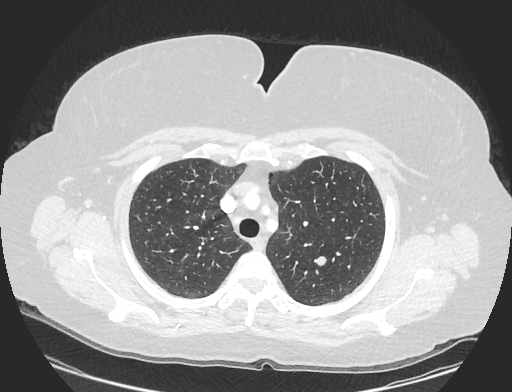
Thoracic CT, axial slice at the level of the upper lung zones, lung window.
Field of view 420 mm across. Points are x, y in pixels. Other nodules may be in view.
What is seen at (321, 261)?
Solid nodule in the left upper lobe, about 0.8 x 0.8 cm.